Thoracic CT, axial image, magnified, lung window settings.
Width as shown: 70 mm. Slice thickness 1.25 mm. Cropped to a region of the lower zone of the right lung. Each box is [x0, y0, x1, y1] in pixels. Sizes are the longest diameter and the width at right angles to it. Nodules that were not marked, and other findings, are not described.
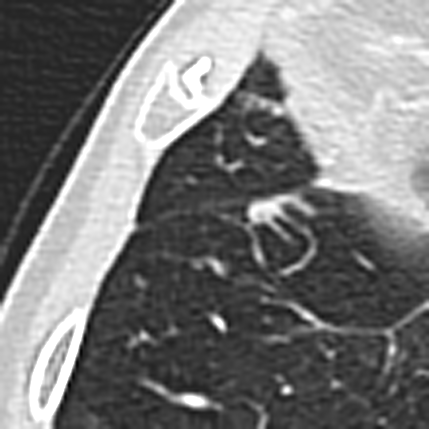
A solid lung nodule is seen in the right lower zone; it measures about 0.5 x 0.3 cm on this slice. It is larger on the slices below. Location on the image: [254, 203, 280, 221].